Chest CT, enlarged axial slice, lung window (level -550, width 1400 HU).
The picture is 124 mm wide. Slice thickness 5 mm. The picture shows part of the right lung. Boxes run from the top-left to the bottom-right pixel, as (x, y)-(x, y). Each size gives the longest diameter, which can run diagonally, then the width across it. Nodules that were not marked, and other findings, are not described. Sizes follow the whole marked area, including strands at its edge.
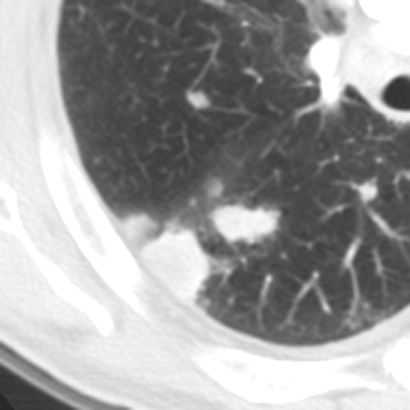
FINDINGS: At least four lesions are seen on this slice. (1) Solid lung mass, 3.4 x 1.7 cm, in the right lung, within (121, 212)-(211, 302). (2) 0.8 x 0.5 cm pulmonary nodule in the right lung, surrounded by aerated lung, within (189, 91)-(211, 111). (3) 2.8 x 1.8 cm cluster of touching nodules or irregular nodule in the right lung, away from the chest wall, within (189, 177)-(279, 241). (4) 0.7 x 0.6 cm pulmonary nodule in the right lung, away from the chest wall, within (361, 182)-(379, 204).
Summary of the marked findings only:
Multiple pulmonary lesions, up to 3.4 cm here.